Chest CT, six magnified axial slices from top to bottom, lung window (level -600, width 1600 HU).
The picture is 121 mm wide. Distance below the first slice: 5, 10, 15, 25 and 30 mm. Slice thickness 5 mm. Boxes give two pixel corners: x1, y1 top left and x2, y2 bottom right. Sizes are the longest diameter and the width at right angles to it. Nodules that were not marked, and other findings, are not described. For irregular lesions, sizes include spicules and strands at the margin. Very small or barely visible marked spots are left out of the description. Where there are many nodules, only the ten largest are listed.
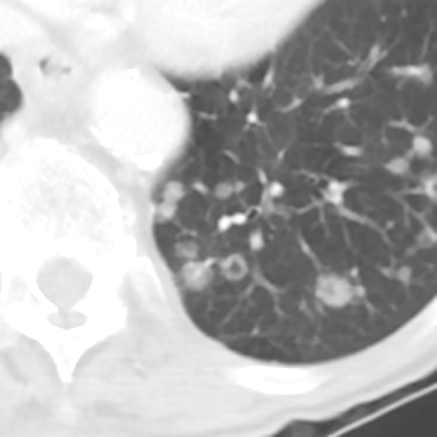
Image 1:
This slice shows at least 11 nodules. (1) Nodule, 14 x 6 mm, within x1=157 y1=182 x2=187 y2=225. (2) Nodule, 8 x 6 mm, within x1=175 y1=241 x2=202 y2=259. (3) 11 x 9 mm nodule, within x1=180 y1=262 x2=218 y2=293. (4) Solid nodule, 10 x 6 mm, within x1=213 y1=180 x2=244 y2=198. (5) 8 mm nodule, within x1=222 y1=252 x2=247 y2=277. (6) Nodule, 16 x 11 mm, within x1=309 y1=273 x2=366 y2=310. (7) Nodule, 6 mm, away from the chest wall, within x1=390 y1=155 x2=410 y2=179. (8) Nodule, 11 x 6 mm, subpleural, within x1=404 y1=225 x2=434 y2=256. (9) Nodule, 6 mm, surrounded by aerated lung, within x1=412 y1=136 x2=431 y2=158. (10) 7 mm nodule, within x1=412 y1=61 x2=434 y2=85.
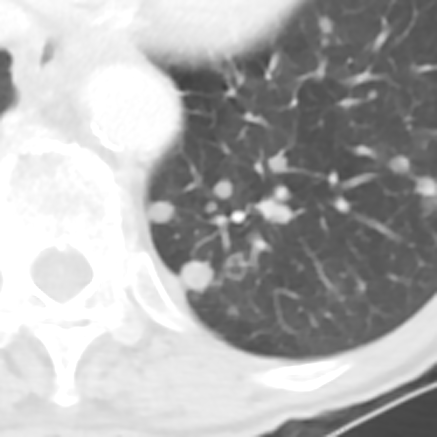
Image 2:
At least eight nodules are seen on this slice. (1) 7 mm nodule, within x1=150 y1=203 x2=174 y2=221. (2) 11 x 9 mm nodule, within x1=175 y1=260 x2=212 y2=291. (3) 7 mm solid nodule, within x1=215 y1=178 x2=233 y2=202. (4) 8 mm nodule, within x1=222 y1=254 x2=251 y2=279. (5) 12 x 10 mm solid nodule, within x1=257 y1=186 x2=291 y2=223. (6) Nodule, 6 mm, away from the chest wall, within x1=269 y1=154 x2=286 y2=174. (7) 8 x 5 mm nodule, within x1=318 y1=19 x2=331 y2=48. (8) Nodule, 7 mm, away from the chest wall, within x1=389 y1=157 x2=410 y2=174.
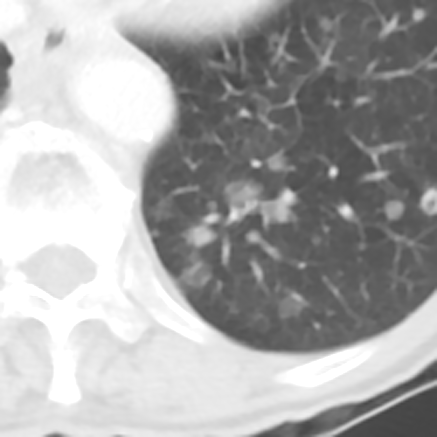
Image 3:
This slice shows at least seven nodules. (1) 8 mm nodule, within x1=185 y1=257 x2=212 y2=286. (2) 10 x 8 mm solid nodule, within x1=185 y1=220 x2=216 y2=251. (3) 4 mm nodule, away from the chest wall, within x1=248 y1=229 x2=261 y2=242. (4) 20 x 12 mm cluster of touching nodules or irregular nodule, within x1=227 y1=180 x2=296 y2=228. (5) 6 mm nodule, surrounded by aerated lung, within x1=269 y1=150 x2=291 y2=171. (6) 6 mm nodule, surrounded by aerated lung, within x1=386 y1=203 x2=405 y2=221. (7) 4 mm nodule, away from the chest wall, within x1=414 y1=7 x2=424 y2=22.
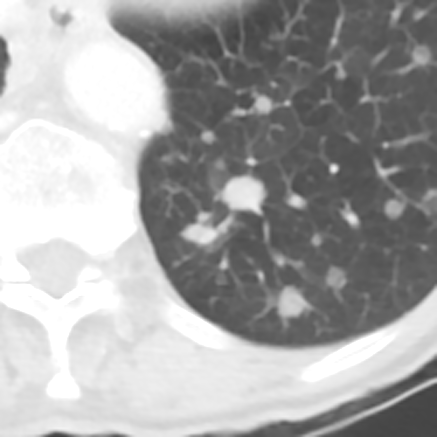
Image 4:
This slice shows at least nine nodules. (1) 11 x 9 mm irregular nodule or cluster of touching nodules, within x1=180 y1=210 x2=216 y2=244. (2) Nodule, 4 mm, away from the chest wall, within x1=202 y1=133 x2=216 y2=144. (3) 12 x 10 mm solid nodule, within x1=224 y1=180 x2=265 y2=212. (4) 5 mm nodule, surrounded by aerated lung, within x1=256 y1=100 x2=272 y2=114. (5) Nodule, 8 mm, subpleural, within x1=276 y1=287 x2=300 y2=314. (6) 4 mm nodule, surrounded by aerated lung, within x1=313 y1=234 x2=321 y2=247. (7) Nodule, 7 mm, within x1=325 y1=269 x2=345 y2=289. (8) Nodule, 6 mm, away from the chest wall, within x1=386 y1=199 x2=403 y2=219. (9) 7 x 5 mm nodule, surrounded by aerated lung, within x1=414 y1=45 x2=431 y2=66.
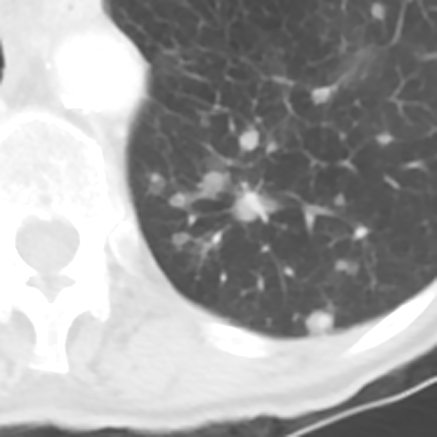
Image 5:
12 nodules are seen on this slice. (1) 5 mm nodule, within x1=150 y1=178 x2=165 y2=193. (2) Nodule, 6 x 4 mm, away from the chest wall, within x1=169 y1=192 x2=188 y2=206. (3) 5 mm nodule, within x1=175 y1=231 x2=191 y2=248. (4) 10 x 8 mm solid nodule, within x1=197 y1=171 x2=228 y2=200. (5) Nodule, 6 mm, surrounded by aerated lung, within x1=239 y1=131 x2=258 y2=153. (6) Solid nodule, 13 x 9 mm, within x1=231 y1=192 x2=277 y2=225. (7) Nodule, 7 mm, against the costal pleura, within x1=308 y1=311 x2=333 y2=329. (8) Nodule, 6 x 4 mm, away from the chest wall, within x1=313 y1=88 x2=333 y2=102. (9) 5 mm nodule, surrounded by aerated lung, within x1=372 y1=2 x2=387 y2=20. (10) Nodule, 6 x 3 mm, surrounded by aerated lung, within x1=376 y1=133 x2=396 y2=142.
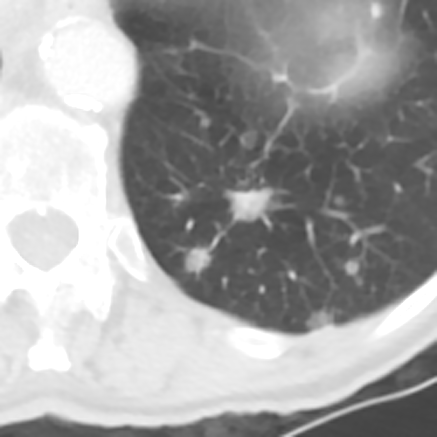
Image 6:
At least seven nodules are seen on this slice. (1) Nodule, 9 x 7 mm, subpleural, within x1=185 y1=248 x2=212 y2=275. (2) Nodule, 3 mm, surrounded by aerated lung, within x1=201 y1=117 x2=212 y2=125. (3) Nodule, 6 x 4 mm, within x1=237 y1=136 x2=258 y2=149. (4) 14 x 10 mm solid nodule, within x1=229 y1=187 x2=275 y2=219. (5) 10 x 6 mm nodule, abutting the pleura, within x1=306 y1=308 x2=335 y2=331. (6) 5 x 3 mm nodule, surrounded by aerated lung, within x1=330 y1=194 x2=347 y2=206. (7) 9 x 5 mm cluster of touching nodules or irregular nodule, within x1=344 y1=258 x2=364 y2=286.
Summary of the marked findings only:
Multiple pulmonary nodules.